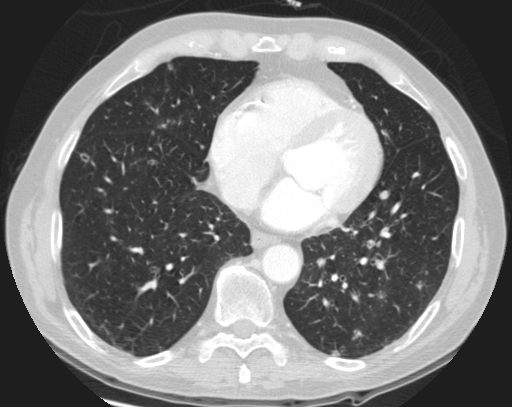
Thoracic CT, transverse slice at the level of the lower lung zones, lung window.
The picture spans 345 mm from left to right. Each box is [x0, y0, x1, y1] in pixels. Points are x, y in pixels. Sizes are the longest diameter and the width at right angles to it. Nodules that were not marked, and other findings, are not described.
FINDINGS: There are six pulmonary nodules on this slice. (1) Solid nodule, 7 mm, in the lower zone of the left lung, within [318, 258, 325, 267]. (2) Nodule, 6 mm, in the lower zone of the left lung, away from the chest wall, within [366, 241, 374, 248]. (3) 4 mm nodule in the lower zone of the left lung, posterior, away from the chest wall, at (370, 295). (4) Nodule, 6 mm, in the lower zone of the left lung, posterior, within [377, 291, 384, 298]. (5) Nodule, 9 mm, in the left lower zone, within [379, 188, 390, 199]. (6) Nodule, 6 mm, in the left lower lung, posteriorly, peripheral, within [417, 281, 424, 288].
Summary: Six pulmonary nodules in the left lung, the largest 9 mm on this slice.